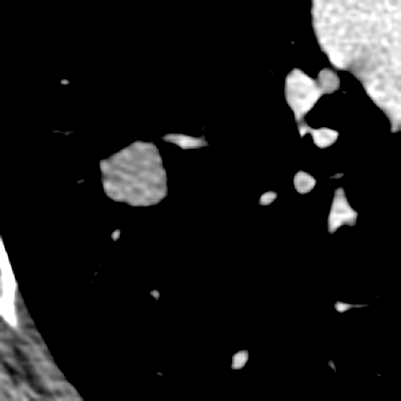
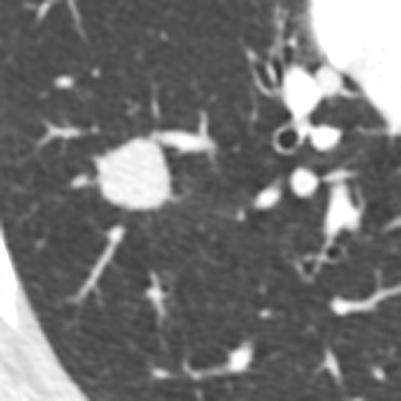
CT of the chest, magnified axial slice, mediastinal window, then lung window.
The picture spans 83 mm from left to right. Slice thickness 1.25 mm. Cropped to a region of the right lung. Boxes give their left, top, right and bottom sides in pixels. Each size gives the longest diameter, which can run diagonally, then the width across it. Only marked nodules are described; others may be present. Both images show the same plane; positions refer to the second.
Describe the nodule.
A solid lung nodule is seen in the right lung, away from the chest wall; it measures about 1.6 x 1.6 cm on this slice.
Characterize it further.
It is dense throughout, with no ground-glass part. It is of soft-tissue attenuation, about 60 HU.
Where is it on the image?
Location on the image: left=99, top=138, right=170, bottom=213.